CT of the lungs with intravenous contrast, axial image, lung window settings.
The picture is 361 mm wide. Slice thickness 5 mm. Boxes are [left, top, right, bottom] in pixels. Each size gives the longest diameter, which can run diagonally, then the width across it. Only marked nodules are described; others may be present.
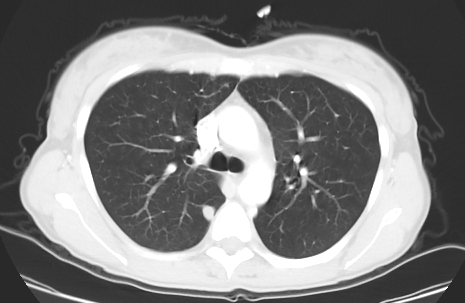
On this image: A nodule is seen in the right lung, posterior; it measures about 1.2 x 0.9 cm on this slice. Location on the image: [203, 206, 213, 221].